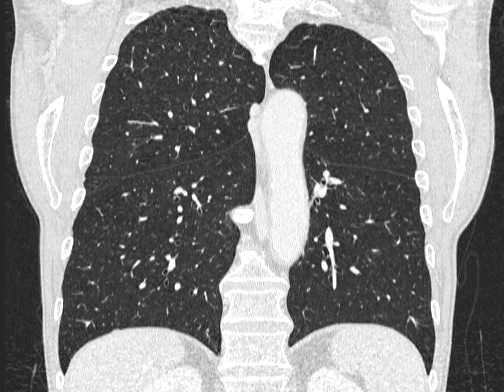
CT of the chest, coronal reformat, lung window (level -500, width 1500 HU).
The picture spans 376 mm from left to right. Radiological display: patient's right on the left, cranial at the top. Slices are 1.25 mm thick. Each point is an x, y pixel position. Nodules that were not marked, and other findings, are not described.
On this image: This plane shows a nodule of about 4 mm in the right lung. Position: (221, 62).